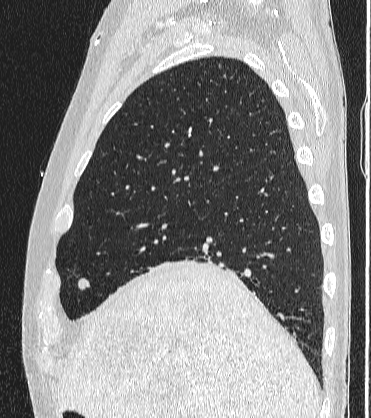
CT of the lungs, contrast-enhanced, sagittal reformatted image, lung window (level -450, width 1500 HU).
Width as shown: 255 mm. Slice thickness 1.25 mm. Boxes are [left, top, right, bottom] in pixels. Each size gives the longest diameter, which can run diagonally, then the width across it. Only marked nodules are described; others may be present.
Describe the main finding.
Solid nodule in the lower lung, anterior, about 10 by 9 mm.
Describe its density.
It is dense throughout, with no ground-glass part.
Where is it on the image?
Location on the image: [78, 278, 90, 290].